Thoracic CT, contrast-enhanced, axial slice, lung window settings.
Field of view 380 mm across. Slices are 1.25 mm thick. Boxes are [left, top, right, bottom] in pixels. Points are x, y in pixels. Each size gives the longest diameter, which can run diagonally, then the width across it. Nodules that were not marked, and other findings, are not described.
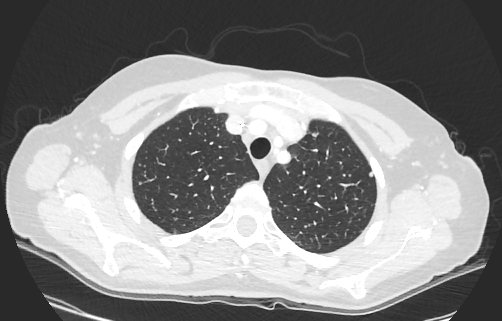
On this image: This slice shows four pulmonary nodules. (1) Nodule, 0.3 x 0.3 cm, in the right upper zone, subpleural, at (140, 165). (2) 0.4 x 0.3 cm nodule in the right upper zone, peripheral, at (140, 184). (3) 0.6 x 0.5 cm nodule in the upper zone of the left lung, anterior, close to the pleura, within [313, 132, 319, 138]. (4) 0.5 x 0.4 cm nodule in the upper zone of the left lung, in contact with the chest wall pleura, at (371, 175).
Summary: Four pulmonary nodules in both lungs, the largest 0.6 cm on this slice.